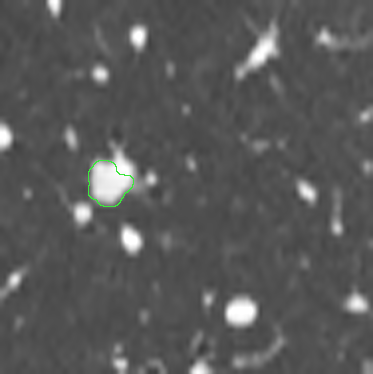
CT of the chest, targeted sagittal reformatted image, lung window settings.
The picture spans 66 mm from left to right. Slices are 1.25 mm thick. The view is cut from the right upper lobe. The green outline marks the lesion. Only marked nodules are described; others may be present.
This plane shows a solid lesion of about 8 mm in the right upper lobe. It is of uniform soft-tissue density and hides the vessels within it.